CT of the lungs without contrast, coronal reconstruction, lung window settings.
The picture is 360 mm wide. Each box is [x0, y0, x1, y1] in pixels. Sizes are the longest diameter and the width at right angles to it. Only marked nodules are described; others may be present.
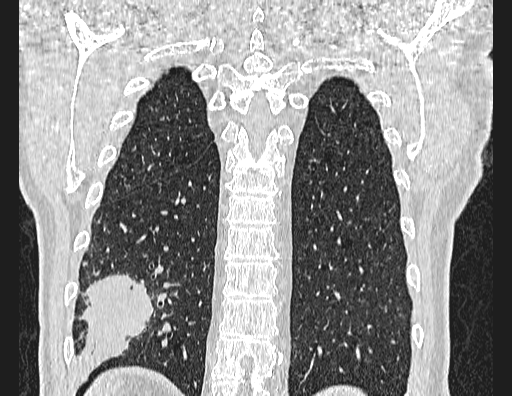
There is a lobulated or irregular solid lung mass in the right lower lung, measuring about 91 x 52 mm. It lies within [74, 273, 152, 393].